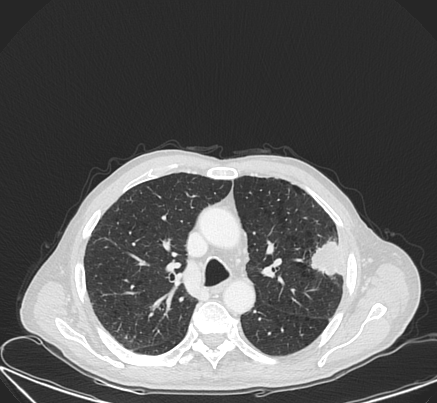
CT of the chest with intravenous contrast, axial image, lung window.
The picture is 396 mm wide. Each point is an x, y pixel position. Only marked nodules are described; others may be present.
Findings: There is a solid mass in the left upper lung, measuring about 3.4 x 3.1 cm. Position: (330, 258).